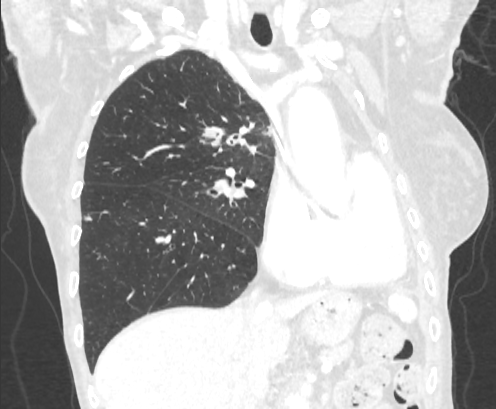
Thoracic CT, contrast-enhanced, coronal reformatted image, lung window.
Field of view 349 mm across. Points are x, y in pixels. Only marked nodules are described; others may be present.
Description: There is a solid nodule in the right lung, measuring about 4 mm. It is of uniform soft-tissue density and hides the vessels within it. It lies at (86, 218).